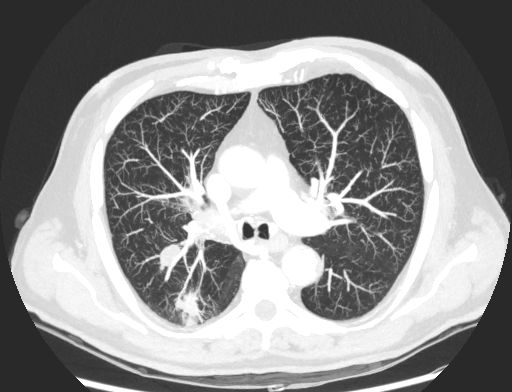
CT of the lungs, contrast-enhanced, axial maximum intensity projection, 11 mm slab, lung window (level -550, width 1400 HU).
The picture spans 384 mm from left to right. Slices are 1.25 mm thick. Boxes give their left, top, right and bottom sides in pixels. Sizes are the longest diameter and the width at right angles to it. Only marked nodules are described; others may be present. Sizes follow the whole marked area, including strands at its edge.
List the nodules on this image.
At least two lesions are seen on this projection. (1) Solid nodule, 26 by 17 mm, in the right lung, within left=159, top=244, right=181, bottom=277. (2) 32 by 28 mm group of merging nodules or irregular mass in the right mid zone, posterior, within left=173, top=287, right=204, bottom=326.